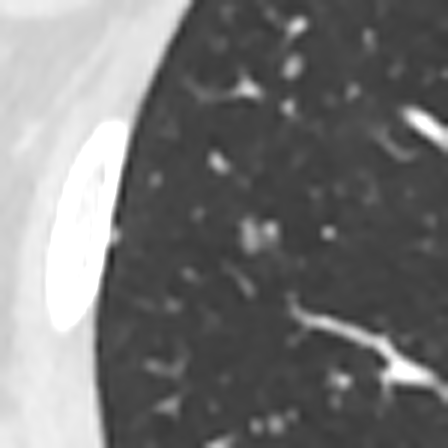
Chest CT, targeted axial image, lung window (level -550, width 1400 HU).
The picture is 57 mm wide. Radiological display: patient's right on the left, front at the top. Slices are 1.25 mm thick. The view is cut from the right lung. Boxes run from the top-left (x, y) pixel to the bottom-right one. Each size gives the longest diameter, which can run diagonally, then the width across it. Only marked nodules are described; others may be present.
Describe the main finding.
This slice shows a nodule of about 5 mm in the right lung. This slice passes near its lower edge.
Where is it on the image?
Position: (239, 221) to (268, 255).